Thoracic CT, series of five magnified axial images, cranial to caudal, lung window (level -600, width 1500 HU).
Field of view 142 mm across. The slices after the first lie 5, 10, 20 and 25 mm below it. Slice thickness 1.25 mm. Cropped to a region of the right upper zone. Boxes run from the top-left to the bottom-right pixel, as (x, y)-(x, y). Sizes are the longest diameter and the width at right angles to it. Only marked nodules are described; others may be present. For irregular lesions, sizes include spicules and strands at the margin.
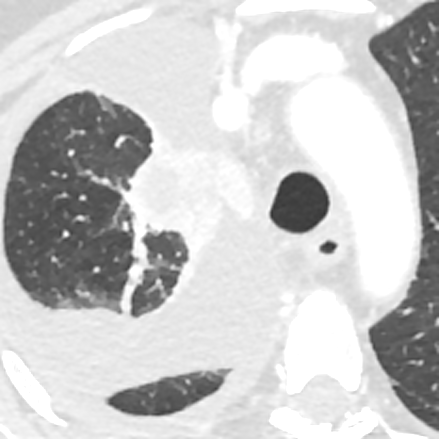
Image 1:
This slice shows an irregular solid mass of about 46 x 39 mm in the right upper zone, abutting the mediastinal or hilar structures. It is of uniform soft-tissue density and hides the vessels within it. It lies within (125, 133)-(250, 268).
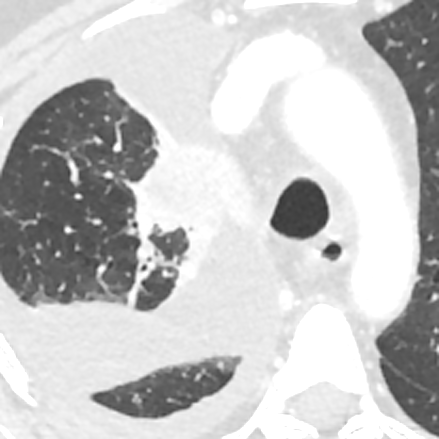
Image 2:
At this level it is about 53 x 38 mm. Location on the image: (132, 120)-(253, 280).
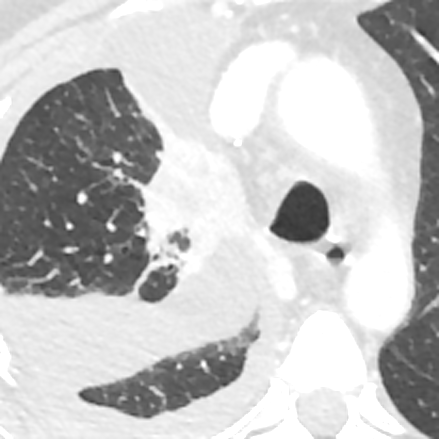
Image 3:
The mass measures about 53 x 34 mm here. Position: (137, 118)-(248, 276).
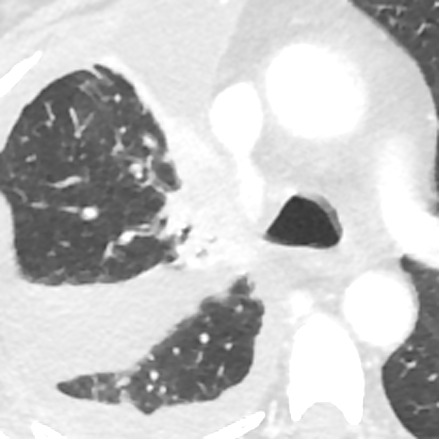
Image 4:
It measures about 56 x 27 mm on this slice. Its bounding box is (160, 117)-(253, 270).
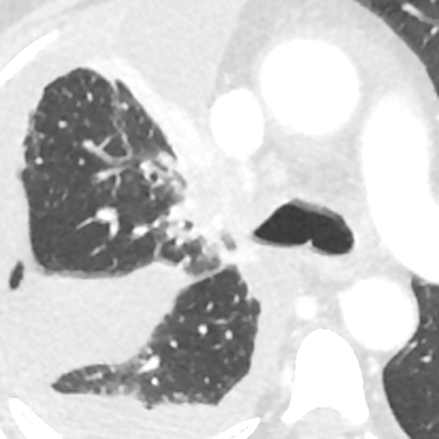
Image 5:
The mass measures about 26 x 23 mm here. It is larger on the slices above. Position: (179, 149)-(241, 225).
Summary: Solid mass in the right upper lung, up to 56 mm on these images. A lung mass over 3 cm is treated as cancer until proven otherwise and usually needs PET/CT and tissue sampling.